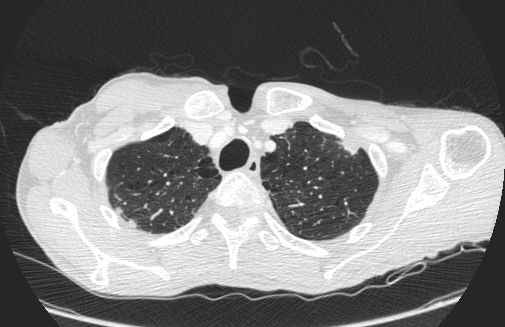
CT of the lungs, transverse slice, lung window.
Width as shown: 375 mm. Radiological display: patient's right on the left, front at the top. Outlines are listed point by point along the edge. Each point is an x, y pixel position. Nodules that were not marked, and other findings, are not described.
FINDINGS: Solid nodule in the upper zone of the left lung, anterior, about 19 by 12 mm. Outline: 335,142 349,152 352,156 357,153 360,147 354,143 339,138 339,140.